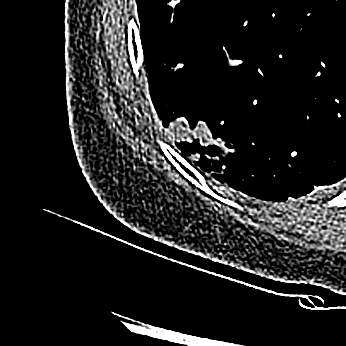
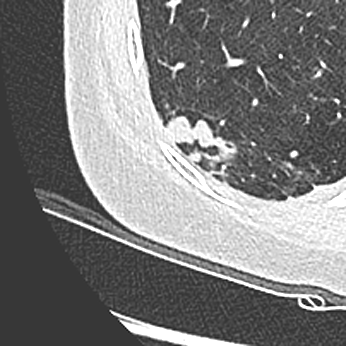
CT of the chest, transverse slice, magnified, mediastinal window, then lung window.
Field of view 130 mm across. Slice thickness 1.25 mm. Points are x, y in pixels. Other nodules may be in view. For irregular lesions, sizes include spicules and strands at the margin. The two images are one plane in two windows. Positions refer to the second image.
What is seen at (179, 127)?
Irregular nodule or cluster of touching nodules in the lung, in contact with the chest wall pleura, about 2.8 x 1.7 cm. It is dense throughout, with no ground-glass part. On the soft-tissue window it remains visible, about 60 HU.